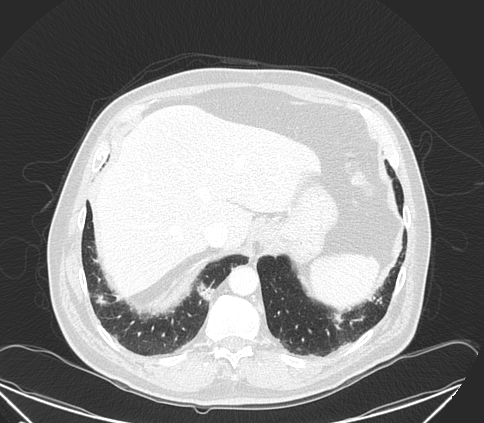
Chest CT, contrast-enhanced, axial slice, lung window settings.
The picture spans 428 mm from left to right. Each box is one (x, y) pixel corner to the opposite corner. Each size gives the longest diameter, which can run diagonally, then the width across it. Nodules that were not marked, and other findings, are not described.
This slice shows two pulmonary nodules. (1) Solid nodule, 1.9 x 1.7 cm, in the right basal lung, within (197, 281) to (215, 301). (2) Solid nodule, 1.2 x 1.0 cm, in the left basal lung, posterior, within (333, 313) to (344, 324).